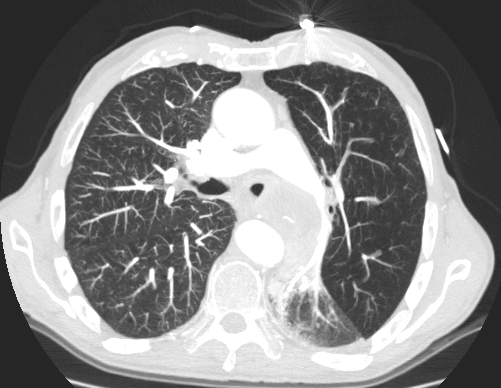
CT of the lungs, contrast-enhanced, axial MIP over 8 mm, lung window.
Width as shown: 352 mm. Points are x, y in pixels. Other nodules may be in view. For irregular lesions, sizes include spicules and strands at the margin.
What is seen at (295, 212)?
Solid mass in the left lung, about 71 by 45 mm.